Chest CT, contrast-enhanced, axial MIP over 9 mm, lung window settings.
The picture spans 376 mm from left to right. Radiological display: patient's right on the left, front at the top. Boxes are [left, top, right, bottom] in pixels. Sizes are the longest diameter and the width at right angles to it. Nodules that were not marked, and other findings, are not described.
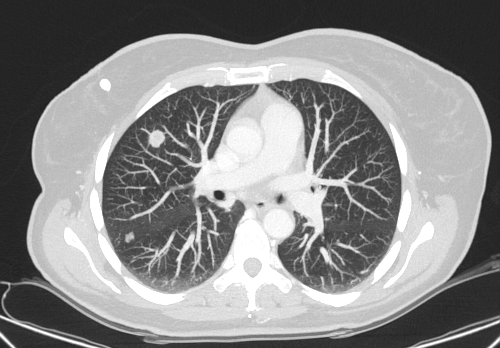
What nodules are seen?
This projection shows two pulmonary nodules. (1) 9 mm solid nodule in the right mid zone, posterior, within [125, 232, 134, 243]. (2) 15 x 13 mm solid nodule in the mid zone of the right lung, anteriorly, within [148, 130, 165, 148].